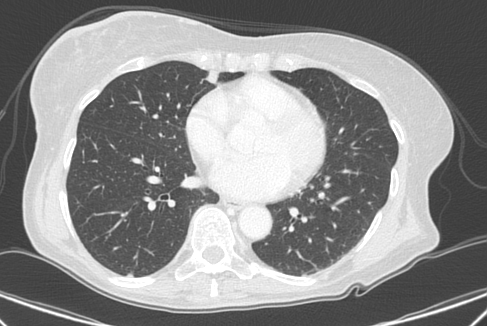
Thoracic CT, contrast-enhanced, transverse slice, lung window (level -600, width 1600 HU).
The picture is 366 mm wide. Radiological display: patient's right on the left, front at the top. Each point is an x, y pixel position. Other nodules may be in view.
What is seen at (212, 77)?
Solid nodule in the right lung, anteriorly, about 1.2 x 1.1 cm. It is of uniform soft-tissue density and hides the vessels within it.